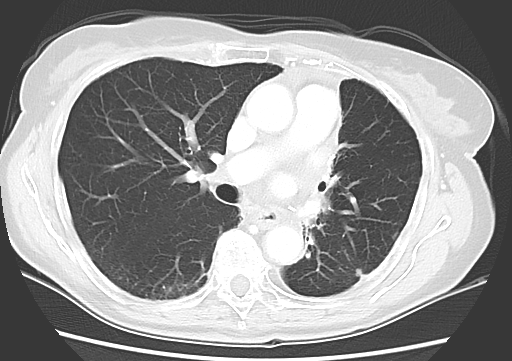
CT of the lungs, contrast-enhanced, series of four axial images, cranial to caudal, lung window.
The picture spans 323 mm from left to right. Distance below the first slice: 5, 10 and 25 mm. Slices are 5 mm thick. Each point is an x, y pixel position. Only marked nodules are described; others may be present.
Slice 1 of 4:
This slice shows a solid lung nodule of about 6 mm in the left mid lung, posteriorly. Position: (359, 272).
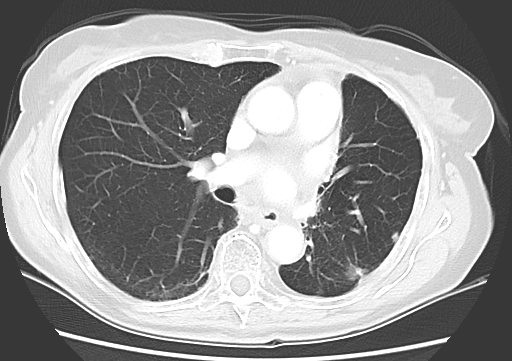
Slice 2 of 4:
This slice shows two pulmonary nodules. (1) Solid lung nodule, 14 x 11 mm, in the left mid lung, posteriorly, at (355, 272). (2) Lung nodule, 7 x 4 mm, in the mid zone of the left lung, posteriorly, in contact with the chest wall pleura, at (395, 236).
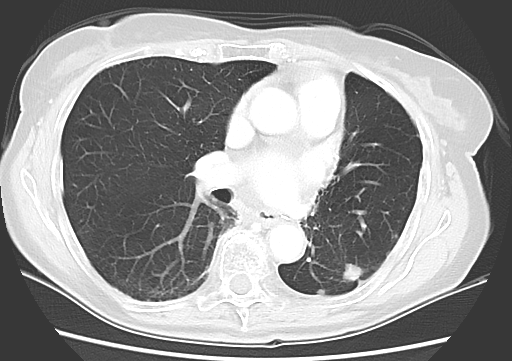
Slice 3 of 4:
Two nodules are seen on this slice. (1) Lung nodule, 6 x 4 mm, in the mid zone of the left lung, posterior, abutting the pleura, at (320, 292). (2) 13 x 12 mm solid lung nodule in the left mid lung, posteriorly, at (351, 273).
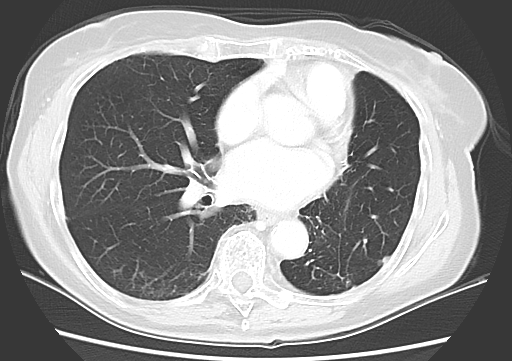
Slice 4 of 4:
This slice shows a solid lung nodule of about 9 x 4 mm in the left lung, posteriorly, abutting the pleura. Location on the image: (386, 258).
IMPRESSION: Multiple pulmonary nodules in the left lung.